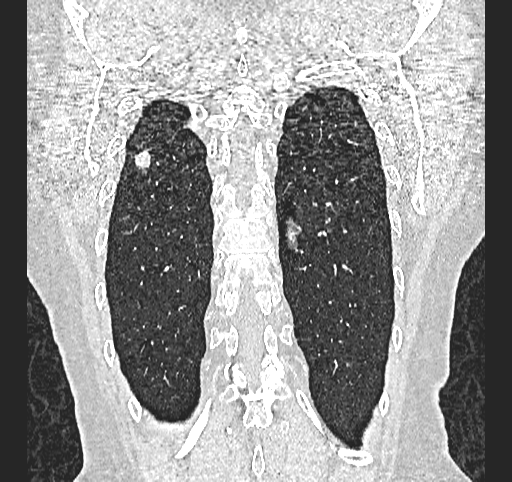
Chest CT, coronal reconstruction, lung window.
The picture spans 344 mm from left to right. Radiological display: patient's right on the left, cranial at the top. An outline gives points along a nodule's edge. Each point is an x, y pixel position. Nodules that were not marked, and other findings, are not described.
Findings: A solid pulmonary nodule is seen in the right lung; it measures about 1.3 x 1.2 cm on this plane. It is of uniform soft-tissue density and hides the vessels within it. Its edge follows 148,151 143,151 141,153 136,154 134,157 135,163 140,168 145,168 149,166 150,156.